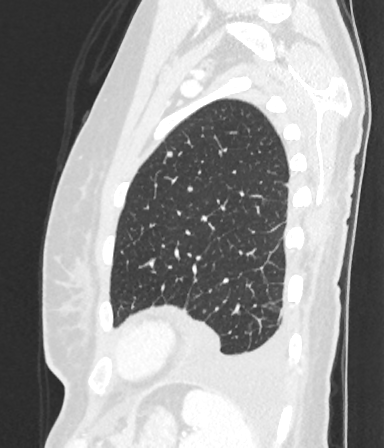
CT of the chest, sagittal reconstruction, lung window.
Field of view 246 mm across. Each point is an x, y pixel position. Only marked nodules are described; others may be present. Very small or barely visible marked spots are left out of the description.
FINDINGS: There is a nodule in the upper zone, measuring about 4 mm. It lies at (169, 153).
Impression: Upper lung: nodule, mean diameter 4 mm.